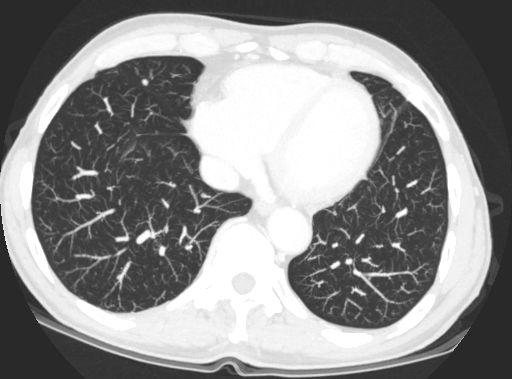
CT of the lungs, contrast-enhanced, 9 mm axial MIP, lung window settings.
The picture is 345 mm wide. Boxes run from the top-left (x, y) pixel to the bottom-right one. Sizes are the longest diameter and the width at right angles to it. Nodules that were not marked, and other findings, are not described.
- Findings: There is a nodule in the right lower lung, anteriorly, measuring about 0.5 x 0.5 cm.
- Position: It lies within (142, 79) to (149, 86).
- Impression: Lower zone of the right lung: nodule, 0.5 cm in average diameter.